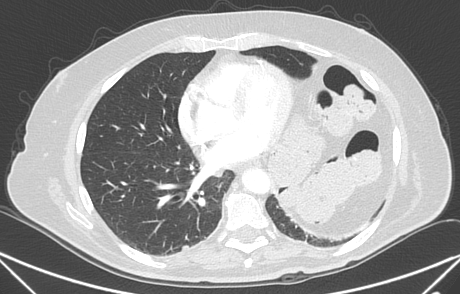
Chest CT with intravenous contrast, axial image, lung window (level -600, width 1600 HU).
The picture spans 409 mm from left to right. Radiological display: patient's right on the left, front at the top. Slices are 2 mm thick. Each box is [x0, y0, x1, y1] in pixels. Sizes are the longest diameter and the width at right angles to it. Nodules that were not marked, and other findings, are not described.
Oval solid nodule in the right lower zone, posteriorly, about 8 x 4 mm. It lies within [182, 245, 189, 250].